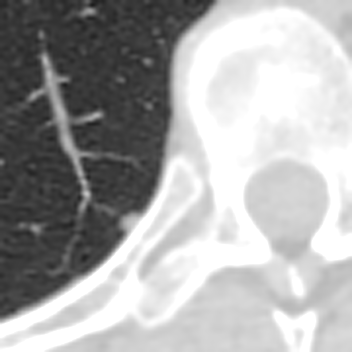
Thoracic CT, magnified axial slice, lung window settings.
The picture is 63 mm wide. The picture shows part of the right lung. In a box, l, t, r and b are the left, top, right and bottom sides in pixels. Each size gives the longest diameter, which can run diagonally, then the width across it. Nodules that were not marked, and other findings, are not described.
Description: Nodule in the right lung, about 0.4 x 0.4 cm. Position: l=118, t=211, r=140, b=232.
Impression: Nodule in the right lung, 0.4 cm in average diameter.